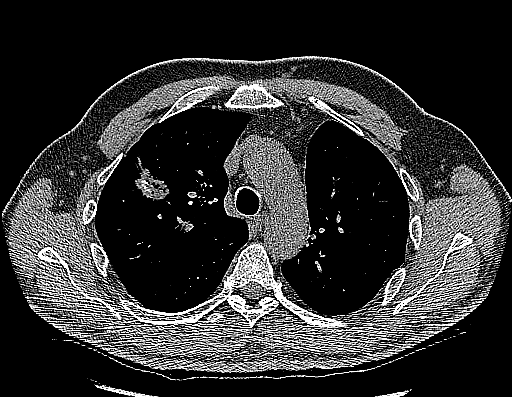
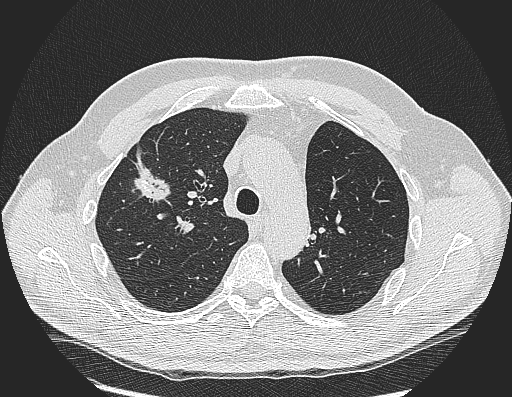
CT of the lungs, axial slice, mediastinal window, then lung window.
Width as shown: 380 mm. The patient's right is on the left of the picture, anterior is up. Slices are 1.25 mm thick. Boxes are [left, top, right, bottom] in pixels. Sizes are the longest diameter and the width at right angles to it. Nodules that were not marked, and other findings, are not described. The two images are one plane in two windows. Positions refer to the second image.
Description: This slice shows a solid nodule of about 29 by 19 mm in the right upper lobe. Position: [135, 167, 172, 201].
Summary: Right upper lobe: solid nodule, 29 mm.